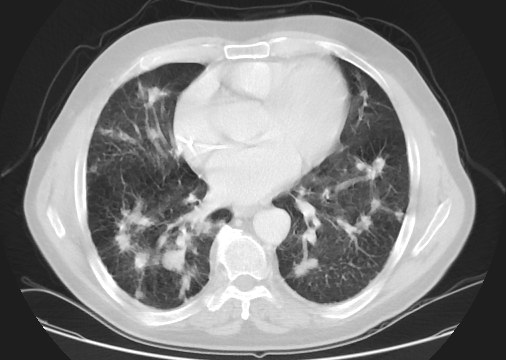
CT of the lungs, seven axial slices from top to bottom, lung window.
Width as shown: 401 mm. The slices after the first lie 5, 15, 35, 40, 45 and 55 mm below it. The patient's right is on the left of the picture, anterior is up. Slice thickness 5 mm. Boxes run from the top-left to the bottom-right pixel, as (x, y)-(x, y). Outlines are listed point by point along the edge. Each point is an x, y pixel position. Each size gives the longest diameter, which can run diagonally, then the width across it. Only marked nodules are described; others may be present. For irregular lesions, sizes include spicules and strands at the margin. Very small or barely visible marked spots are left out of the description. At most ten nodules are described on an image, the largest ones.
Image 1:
Numerous pulmonary lesions are seen on this slice. (1) Cluster of touching nodules or irregular nodule, 1.5 x 0.9 cm, in the right lung, within (118, 131)-(135, 145). (2) Irregular mass or group of merging nodules, 4.8 x 2.7 cm, in the right lung, posterior, outline (142, 197) (131, 213) (121, 209) (123, 219) (118, 223) (117, 236) (120, 253) (124, 249) (130, 250) (129, 233) (124, 232) (127, 224) (150, 226) (152, 223) (141, 211). (3) Solid pulmonary nodule, 1.9 x 1.5 cm, in the right lung, posteriorly, outline (151, 252) (140, 252) (134, 256) (133, 255) (133, 262) (140, 273) (147, 264) (149, 264) (149, 258). (4) Irregular nodule or cluster of touching nodules, 2.2 x 1.4 cm, in the right lung, within (146, 85)-(168, 109). (5) Irregular mass or group of merging nodules, 7.2 x 3.1 cm, in the right lung, posteriorly, within (162, 220)-(225, 298). (6) 2.2 x 1.2 cm pulmonary nodule in the left lung, posterior, surrounded by aerated lung, outline (318, 261) (315, 259) (309, 259) (303, 263) (295, 265) (294, 272) (297, 275) (303, 276) (311, 270) (314, 270) (317, 268) (319, 265). (7) 2.2 x 0.8 cm pulmonary nodule in the left lung, outline (371, 213) (369, 216) (365, 217) (361, 223) (356, 226) (352, 233) (355, 232) (358, 234) (361, 234) (370, 226) (372, 223). (8) 2.3 x 1.8 cm cluster of touching nodules or irregular nodule in the left lung, away from the chest wall, outline (381, 156) (377, 157) (372, 163) (367, 163) (362, 161) (356, 165) (356, 167) (362, 168) (365, 170) (369, 181) (376, 179) (383, 169) (383, 159). (9) Pulmonary nodule, 1.2 x 0.8 cm, in the left lung, within (371, 199)-(382, 211). (10) Pulmonary nodule, 0.9 x 0.8 cm, in the left lung, against the costal pleura, within (393, 212)-(404, 220).
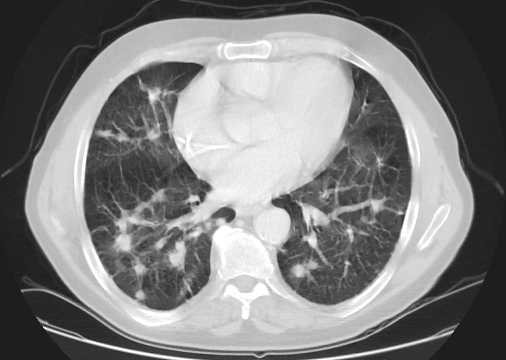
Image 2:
This slice shows many lesions. (1) Group of merging nodules or irregular mass, 3.6 x 1.4 cm, in the right lung, posterior, outline (123, 208) (122, 215) (116, 222) (116, 225) (119, 228) (119, 233) (114, 238) (114, 242) (119, 250) (127, 253) (131, 247) (130, 237) (126, 234) (126, 213) (128, 208). (2) 1.2 x 0.8 cm lesion in the right lung, within (117, 132)-(131, 141). (3) Irregular mass or group of merging nodules, 3.0 x 1.1 cm, in the right lung, posterior, outline (163, 188) (160, 187) (150, 196) (150, 199) (146, 203) (142, 203) (137, 208) (132, 209) (136, 213) (141, 214) (149, 206) (150, 203) (162, 202) (163, 201). (4) Cluster of touching nodules or irregular nodule, 2.1 x 1.5 cm, in the right lung, within (140, 85)-(162, 104). (5) 1.2 x 0.9 cm pulmonary nodule in the right lung, outline (154, 129) (145, 136) (151, 141) (153, 139) (159, 137) (159, 132). (6) Solid pulmonary nodule, 2.4 x 1.6 cm, in the right lung, posteriorly, outline (183, 240) (178, 240) (176, 242) (177, 250) (168, 257) (166, 256) (172, 268) (174, 269) (180, 269) (183, 267) (186, 254) (186, 245). (7) Elongated opacity, 2.4 x 0.8 cm, in the right lung, posteriorly, outline (226, 222) (223, 218) (219, 218) (214, 222) (203, 223) (197, 227) (197, 230) (199, 231) (210, 230) (212, 228) (219, 226). (8) 2.1 x 1.1 cm pulmonary nodule in the left lung, posterior, away from the chest wall, outline (317, 263) (310, 262) (307, 263) (306, 265) (298, 264) (291, 265) (292, 270) (297, 275) (304, 276) (312, 268) (315, 268) (317, 266). (9) 2.0 x 1.1 cm pulmonary nodule in the left lung, surrounded by aerated lung, outline (310, 208) (310, 215) (315, 224) (327, 225) (331, 220) (326, 218) (319, 210) (316, 208). (10) 1.6 x 1.1 cm pulmonary nodule in the left lung, surrounded by aerated lung, outline (386, 199) (371, 200) (371, 205) (373, 208) (374, 214) (380, 210).
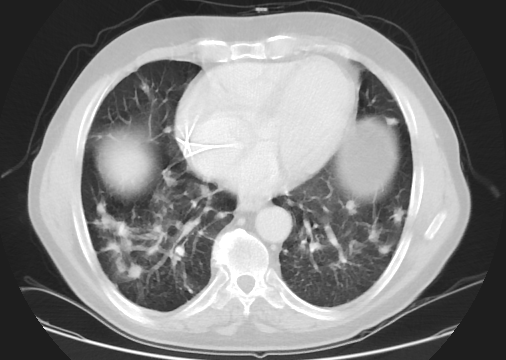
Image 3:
Numerous pulmonary lesions are seen on this slice. (1) Group of merging nodules or irregular mass, 4.8 x 3.0 cm, in the right lung, posteriorly, outline (99, 202) (96, 206) (101, 220) (96, 220) (98, 227) (119, 238) (118, 242) (110, 240) (108, 246) (100, 251) (116, 250) (119, 255) (131, 253) (126, 223) (109, 213) (105, 204). (2) 2.4 x 1.7 cm irregular nodule or cluster of touching nodules in the right lower lobe, posteriorly, outline (116, 260) (116, 265) (120, 272) (128, 272) (130, 278) (137, 279) (142, 275) (144, 262) (143, 261) (139, 265) (132, 264) (128, 267) (121, 262) (121, 260) (117, 259). (3) Irregular nodule or cluster of touching nodules, 2.6 x 1.1 cm, in the right lower lobe, posteriorly, outline (159, 224) (153, 229) (158, 235) (158, 242) (148, 251) (150, 255) (155, 252) (158, 243) (164, 239) (166, 234) (162, 231) (162, 227). (4) 1.6 x 1.1 cm irregular nodule or cluster of touching nodules in the right lower lung, surrounded by aerated lung, outline (163, 172) (162, 174) (170, 186) (177, 185) (176, 180) (172, 179) (169, 176) (171, 170). (5) 1.0 x 0.7 cm pulmonary nodule in the right lower zone, within (200, 184)-(210, 195). (6) Pulmonary nodule, 0.8 x 0.7 cm, in the left lower zone, posteriorly, within (311, 243)-(321, 250). (7) Pulmonary nodule, 1.3 x 0.9 cm, in the lower zone of the left lung, within (347, 201)-(356, 215). (8) 1.3 x 1.0 cm pulmonary nodule in the left lower zone, within (369, 228)-(380, 242). (9) Pulmonary nodule, 1.0 x 0.6 cm, in the lower zone of the left lung, anteriorly, within (387, 118)-(398, 125). (10) 1.3 x 1.0 cm pulmonary nodule in the lower zone of the left lung, in contact with the chest wall pleura, within (394, 208)-(405, 223).
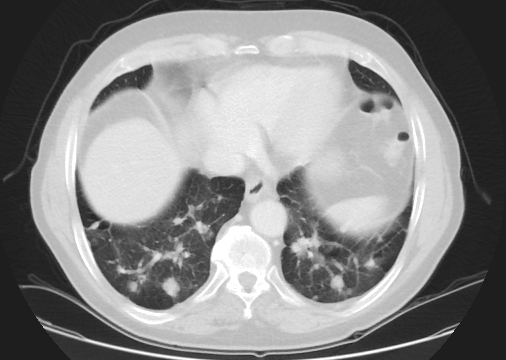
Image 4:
At least eight lesions are seen on this slice. (1) Irregular nodule or cluster of touching nodules, 2.1 x 1.1 cm, in the right lower lobe, posterior, outline (142, 269) (139, 269) (137, 272) (139, 280) (138, 281) (133, 280) (130, 281) (130, 290) (133, 293) (136, 290) (137, 285) (141, 284) (145, 280) (145, 277) (142, 274). (2) Solid pulmonary nodule, 1.9 x 1.6 cm, in the right lower lobe, posterior, outline (157, 285) (171, 297) (176, 297) (179, 293) (178, 283) (172, 276) (163, 283). (3) 2.2 x 1.6 cm irregular nodule or cluster of touching nodules in the right lower lobe, posteriorly, outline (177, 237) (174, 237) (175, 245) (174, 249) (172, 251) (165, 251) (162, 258) (163, 260) (172, 260) (174, 264) (178, 261) (183, 247) (183, 242) (179, 241). (4) 2.7 x 1.2 cm cluster of touching nodules or irregular nodule in the right lower lobe, posterior, outline (202, 204) (189, 206) (188, 213) (181, 219) (174, 219) (174, 223) (178, 225) (185, 217) (189, 217) (194, 220) (194, 212) (199, 210). (5) Solid pulmonary nodule, 1.7 x 0.9 cm, in the right lower lobe, posterior, outline (195, 223) (196, 224) (195, 228) (198, 232) (206, 233) (211, 236) (211, 231) (208, 226). (6) 3.2 x 2.4 cm solid lesion in the left lower lobe, posteriorly, outline (296, 239) (290, 246) (293, 247) (302, 260) (309, 261) (316, 269) (323, 268) (323, 256) (315, 252) (319, 249) (321, 244) (317, 234). (7) Solid lesion, 1.4 x 1.3 cm, in the left lower lobe, posteriorly, outline (338, 274) (331, 278) (330, 286) (332, 288) (340, 291) (345, 285) (345, 283) (343, 281) (342, 276) (340, 274). (8) 0.7 x 0.5 cm pulmonary nodule in the lower zone of the left lung, posterior, within (376, 237)-(382, 245).
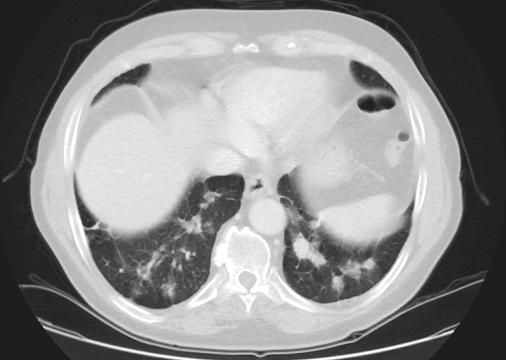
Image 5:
This slice shows at least six lesions. (1) Solid pulmonary nodule, 1.4 x 1.2 cm, in the right lower lobe, posterior, outline (160, 286) (161, 293) (168, 296) (172, 296) (176, 289) (175, 285) (168, 282). (2) 2.2 x 2.0 cm irregular nodule or cluster of touching nodules in the right lower lobe, posteriorly, outline (198, 213) (189, 221) (184, 219) (177, 219) (179, 224) (187, 232) (183, 234) (188, 234) (191, 232) (198, 233) (202, 230) (201, 218). (3) 1.9 x 1.0 cm cluster of touching nodules or irregular nodule in the right lower lobe, posteriorly, outline (219, 195) (213, 194) (204, 195) (203, 197) (206, 200) (206, 202) (200, 204) (200, 208) (206, 209) (209, 205) (215, 202) (216, 199) (219, 197). (4) 3.4 x 2.3 cm irregular mass or group of merging nodules in the left lower lobe, posteriorly, outline (299, 232) (293, 240) (292, 244) (299, 261) (310, 260) (316, 266) (324, 266) (326, 264) (326, 261) (318, 252) (321, 244) (315, 240) (312, 242) (305, 238) (301, 232). (5) Pulmonary nodule, 0.9 x 0.8 cm, in the lower zone of the left lung, within (310, 220)-(320, 229). (6) Irregular mass or group of merging nodules, 4.0 x 1.8 cm, in the left lower lobe, posteriorly, outline (374, 259) (368, 257) (363, 262) (347, 262) (340, 268) (345, 276) (332, 275) (333, 287) (341, 290) (345, 277) (360, 280) (361, 270) (373, 268).
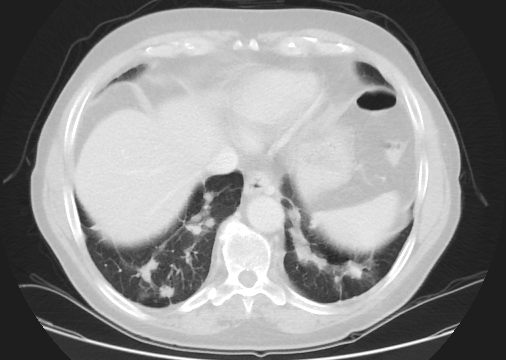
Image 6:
At least six lesions are seen on this slice. (1) 2.1 x 1.4 cm cluster of touching nodules or irregular nodule in the right lower lobe, posterior, outline (153, 257) (147, 264) (139, 270) (139, 274) (141, 278) (149, 283) (150, 281) (154, 281) (151, 279) (151, 272) (155, 271) (157, 266) (157, 263). (2) 1.6 x 1.3 cm solid pulmonary nodule in the right lower lobe, posterior, outline (171, 284) (160, 286) (157, 293) (159, 299) (171, 298) (173, 296) (174, 289). (3) Pulmonary nodule, 1.2 x 0.7 cm, in the right lower lung, posterior, away from the chest wall, within (185, 250)-(191, 264). (4) Group of merging nodules or irregular mass, 3.8 x 2.1 cm, in the right lower lobe, posterior, outline (214, 192) (205, 193) (203, 196) (205, 205) (189, 222) (189, 224) (185, 226) (185, 229) (193, 235) (205, 227) (214, 226) (214, 219) (210, 217) (210, 208) (206, 204) (214, 200). (5) Group of merging nodules or irregular mass, 5.8 x 2.1 cm, in the left lower lobe, posteriorly, outline (288, 209) (292, 225) (287, 233) (298, 262) (303, 265) (313, 264) (320, 273) (324, 272) (330, 266) (325, 258) (316, 257) (310, 251) (310, 244) (302, 233) (297, 211). (6) 1.9 x 1.4 cm solid lesion in the left lower lobe, posterior, outline (340, 267) (343, 269) (342, 274) (347, 274) (350, 278) (361, 278) (362, 267) (359, 264) (353, 263) (347, 260) (346, 263).
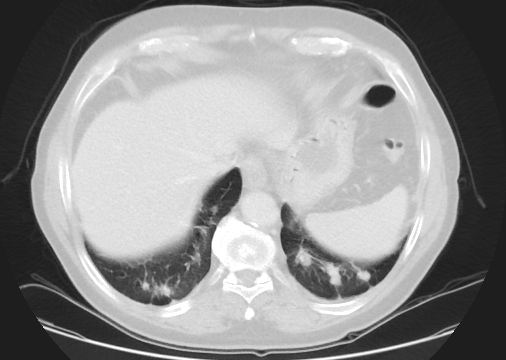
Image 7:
There are four pulmonary nodules on this slice. (1) Solid pulmonary nodule, 1.6 x 0.9 cm, in the right lower lobe, posterior, outline (152, 286) (158, 293) (164, 296) (168, 296) (171, 289) (169, 289) (165, 285). (2) Pulmonary nodule, 0.8 x 0.5 cm, in the right lower zone, within (193, 253)-(199, 263). (3) Solid lesion, 1.9 x 1.3 cm, in the left lower lobe, posteriorly, outline (297, 247) (299, 249) (299, 251) (295, 258) (295, 261) (304, 267) (310, 267) (315, 262) (311, 261) (311, 257) (306, 251). (4) 2.2 x 1.3 cm solid lesion in the left lower lobe, posterior, outline (323, 266) (324, 267) (322, 269) (322, 271) (328, 276) (330, 281) (333, 284) (342, 286) (343, 285) (342, 276) (338, 273) (335, 264) (328, 263).
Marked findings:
These slices show multiple lesions in both lungs.